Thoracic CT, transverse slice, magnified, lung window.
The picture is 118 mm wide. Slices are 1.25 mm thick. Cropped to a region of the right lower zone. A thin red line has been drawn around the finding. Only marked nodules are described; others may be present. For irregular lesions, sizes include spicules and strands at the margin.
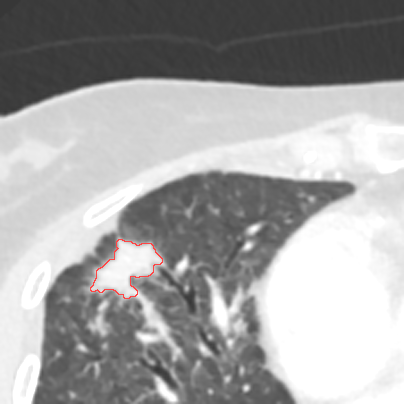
This slice shows a solid nodule of about 2.2 x 1.6 cm in the right lower lung.